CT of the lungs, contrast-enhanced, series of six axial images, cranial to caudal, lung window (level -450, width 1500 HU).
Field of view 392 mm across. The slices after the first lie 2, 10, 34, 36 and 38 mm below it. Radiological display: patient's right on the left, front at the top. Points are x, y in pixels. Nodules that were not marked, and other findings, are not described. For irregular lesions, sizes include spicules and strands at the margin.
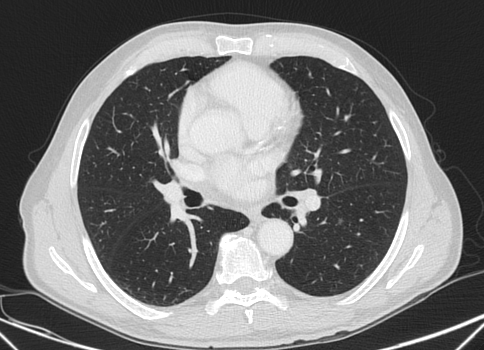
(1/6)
Nodule in the left mid zone, about 5 mm. This slice passes near its upper edge. It lies at (341, 220).
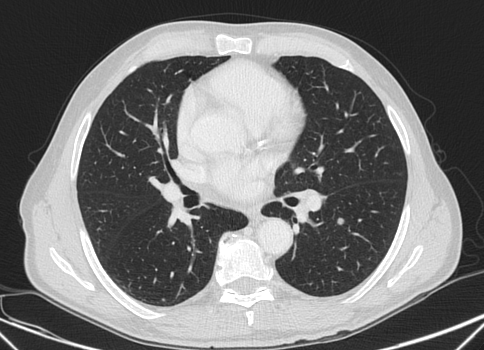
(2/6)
Nodule in the mid zone of the left lung, away from the chest wall, about 6 mm. Location on the image: (341, 221).
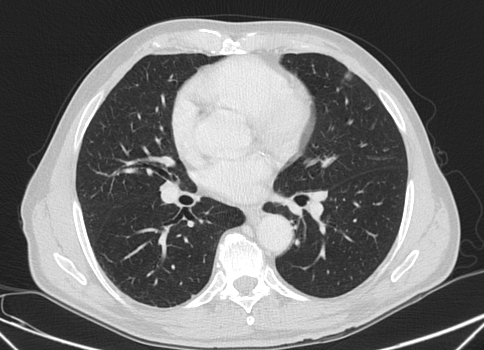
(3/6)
A solid nodule is seen in the left mid zone, anteriorly; it measures about 7 mm on this slice. It is larger on the slices below. It lies at (348, 76).
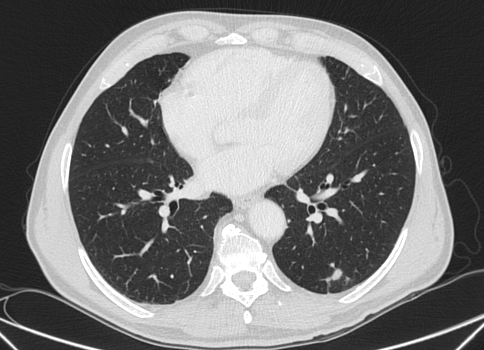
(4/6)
A solid nodule is seen in the left lower lung, posterior, close to the pleura; it measures about 16 x 9 mm on this slice. Location on the image: (338, 273).
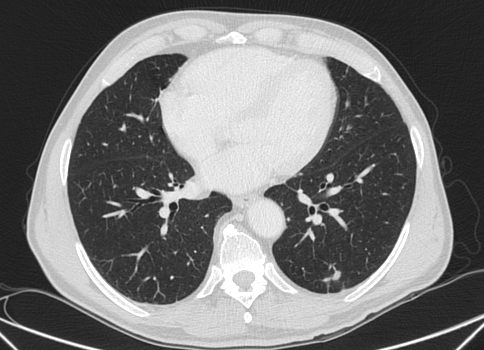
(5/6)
Cluster of touching nodules or irregular nodule in the left lower zone, posteriorly, subpleural, about 16 x 7 mm. It lies at (337, 275).
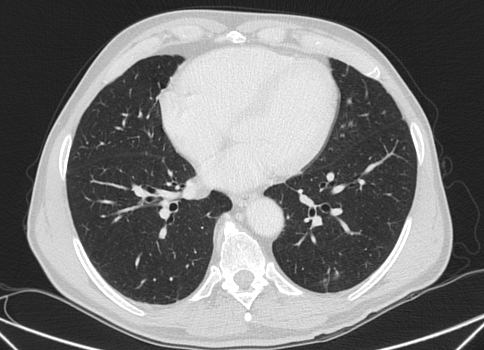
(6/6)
Two nodules are seen on this slice. (1) 4 mm solid nodule in the lower zone of the left lung, posterior, at (325, 280). (2) Solid nodule, 8 x 4 mm, in the lower zone of the left lung, posterior, at (337, 275).
Conclusion: These slices show multiple nodules in the left lung.